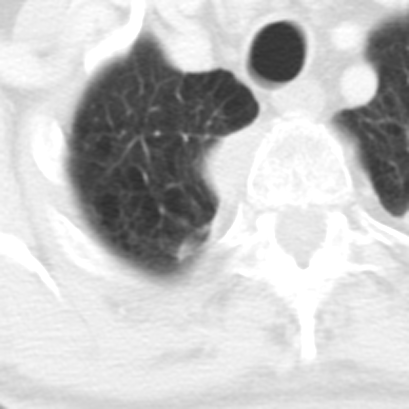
CT of the chest, series of four enlarged axial images, cranial to caudal, lung window settings.
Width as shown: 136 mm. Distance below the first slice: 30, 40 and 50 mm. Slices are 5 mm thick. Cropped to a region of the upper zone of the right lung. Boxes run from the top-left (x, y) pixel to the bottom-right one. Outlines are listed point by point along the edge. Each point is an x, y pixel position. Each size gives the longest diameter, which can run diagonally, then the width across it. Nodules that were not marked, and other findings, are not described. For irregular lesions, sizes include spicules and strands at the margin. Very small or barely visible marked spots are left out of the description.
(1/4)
This slice shows two pulmonary lesions. (1) Lung nodule, 6 mm, in the right lung, abutting the mediastinal or hilar structures, within (179, 240) to (194, 258). (2) 44 by 16 mm solid lung mass in the right upper zone, outline 262,108 251,124 222,137 205,160 205,176 215,193 214,231 225,219 239,195 254,153 263,138 267,121.
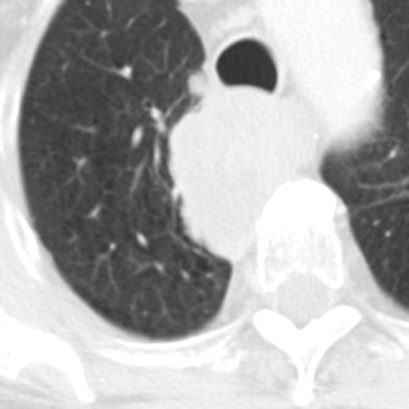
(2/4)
A solid lung mass is seen in the right upper zone, abutting the mediastinal or hilar structures; it measures about 66 by 50 mm on this slice. It is dense throughout, with no ground-glass part. It lies within (167, 74) to (311, 267).
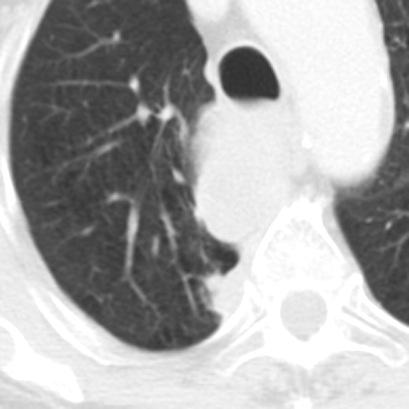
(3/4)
An irregular mass or group of merging nodules is seen in the right upper lung, against the mediastinum or hilum; it measures about 90 by 34 mm on this slice. It lies within (194, 51) to (290, 321).
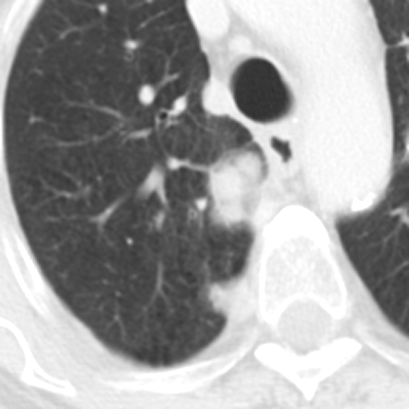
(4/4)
There is a solid lung nodule in the upper zone of the right lung, measuring about 29 by 18 mm. Location on the image: (209, 145) to (258, 231).
Summary: Multiple pulmonary lesions in the right lung.